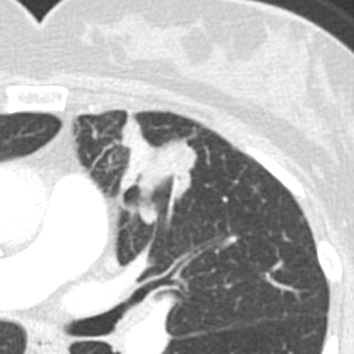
Thoracic CT, axial slice, magnified, lung window.
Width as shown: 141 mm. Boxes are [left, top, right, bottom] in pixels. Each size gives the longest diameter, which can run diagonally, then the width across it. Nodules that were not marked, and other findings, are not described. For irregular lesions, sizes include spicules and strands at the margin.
{"findings": "A solid mass is seen in the lung; it measures about 3.5 x 3.1 cm on this slice.", "position": "Its bounding box is [122, 124, 196, 198]."}